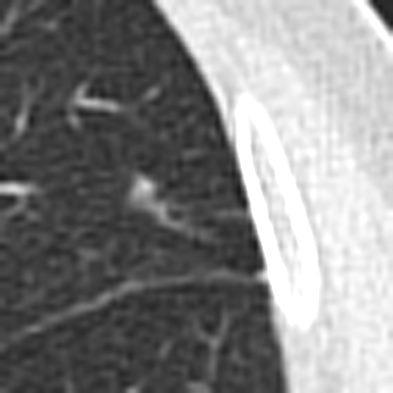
Thoracic CT, targeted axial slice, lung window settings.
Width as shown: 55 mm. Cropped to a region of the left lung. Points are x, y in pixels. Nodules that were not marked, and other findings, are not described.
This slice shows a solid pulmonary nodule of about 6 x 4 mm in the left lung. Position: (148, 197).